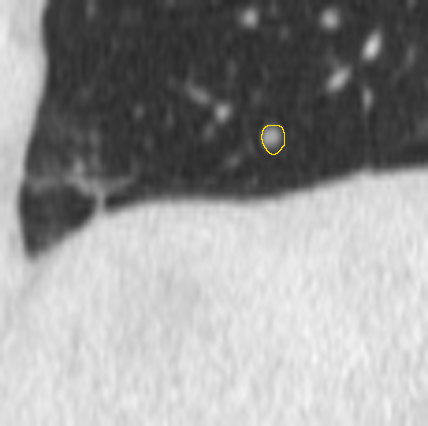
CT of the chest, targeted sagittal reformatted image, lung window.
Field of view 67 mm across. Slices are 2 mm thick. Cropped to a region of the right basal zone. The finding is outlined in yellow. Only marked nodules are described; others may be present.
On this image: There is a nodule in the right basal lung, measuring about 4 mm.
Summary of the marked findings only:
Nodule in the right basal zone, mean diameter 4 mm.